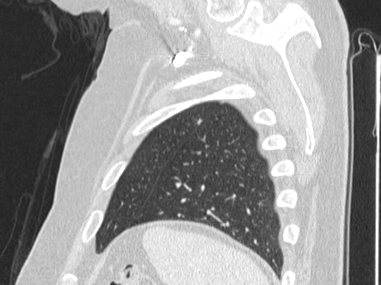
Chest CT, sagittal reconstruction, lung window settings.
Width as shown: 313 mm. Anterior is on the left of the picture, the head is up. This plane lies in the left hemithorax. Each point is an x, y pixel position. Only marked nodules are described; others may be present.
On this image: A nodule is seen in the left upper lobe; it measures about 4 mm on this plane. Position: (200, 121).